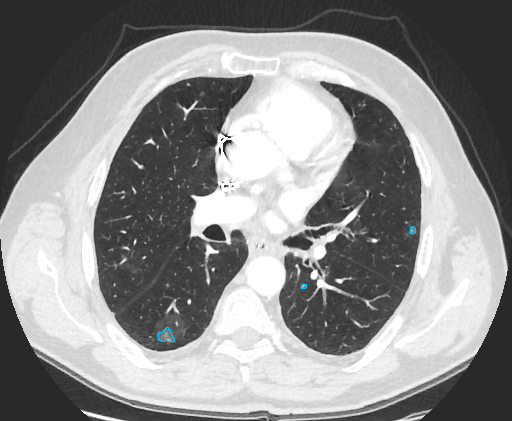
CT of the lungs, transverse slice, lung window.
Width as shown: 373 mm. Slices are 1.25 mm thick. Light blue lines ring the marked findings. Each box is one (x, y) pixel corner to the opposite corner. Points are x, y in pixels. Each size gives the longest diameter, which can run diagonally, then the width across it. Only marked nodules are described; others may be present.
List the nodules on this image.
There are three pulmonary nodules on this slice. (1) Nodule, 11 x 10 mm, in the mid zone of the right lung, posterior, subpleural, within (159, 328) to (173, 340). (2) 3 mm nodule in the left mid zone, posterior, surrounded by aerated lung, at (303, 286). (3) Nodule, 4 mm, in the left mid lung, subpleural, at (412, 229).